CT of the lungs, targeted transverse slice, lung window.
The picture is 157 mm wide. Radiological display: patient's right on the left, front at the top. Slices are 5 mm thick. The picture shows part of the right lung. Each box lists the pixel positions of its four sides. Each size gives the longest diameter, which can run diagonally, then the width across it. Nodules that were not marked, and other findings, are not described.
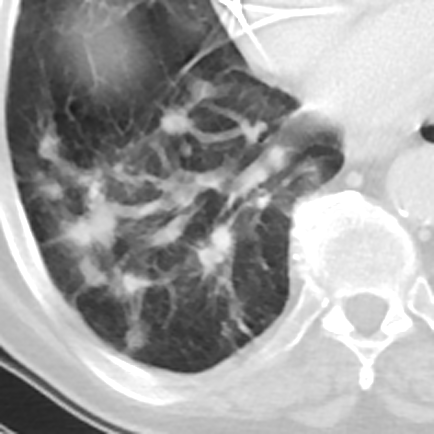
There are four pulmonary nodules on this slice. (1) 2.2 x 1.9 cm solid nodule in the right lung, within left=68, top=200, right=122, bottom=251. (2) 1.2 x 1.0 cm nodule in the right lung, close to the pleura, within left=127, top=318, right=150, bottom=350. (3) 1.4 x 1.3 cm solid nodule in the right lung, within left=162, top=170, right=201, bottom=205. (4) Nodule, 1.3 x 0.9 cm, in the right lung, surrounded by aerated lung, within left=189, top=81, right=220, bottom=104.